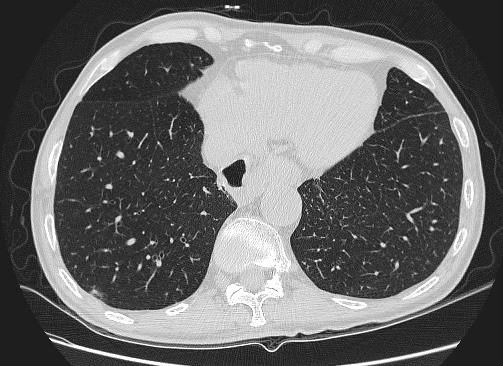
CT of the chest, axial slice through the lower lungs, lung window.
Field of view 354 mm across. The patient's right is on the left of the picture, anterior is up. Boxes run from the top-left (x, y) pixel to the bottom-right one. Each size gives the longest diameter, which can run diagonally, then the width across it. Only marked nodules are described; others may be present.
Findings: There is a nodule in the right lower zone, posteriorly, in contact with the chest wall pleura, measuring about 9 x 5 mm. Location on the image: (91, 289) to (102, 297).
Impression: 9 mm nodule in the right lower lung.